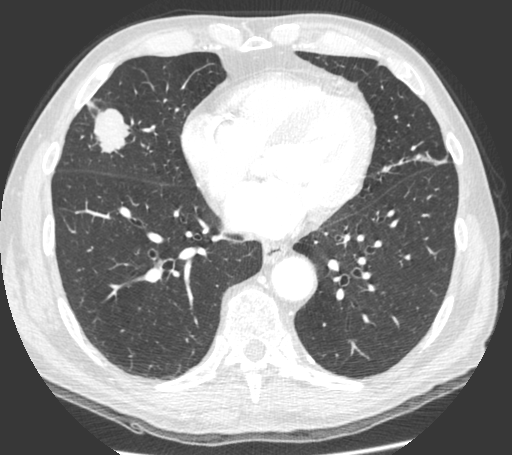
CT of the chest with intravenous contrast, transverse slice, lung window settings.
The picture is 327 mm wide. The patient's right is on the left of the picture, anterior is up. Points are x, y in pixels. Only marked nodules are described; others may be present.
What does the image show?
This slice shows a solid mass of about 2.7 x 2.1 cm in the right lower lung, anteriorly, peripheral.
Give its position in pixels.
It lies at (109, 127).